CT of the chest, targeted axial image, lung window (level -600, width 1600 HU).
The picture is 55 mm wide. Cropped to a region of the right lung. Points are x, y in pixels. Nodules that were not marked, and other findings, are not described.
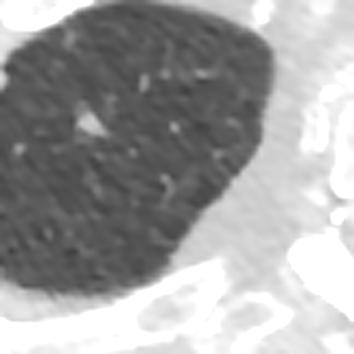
Description: A nodule is seen in the right lung; it measures about 4 by 2 mm on this slice. Position: (91, 122).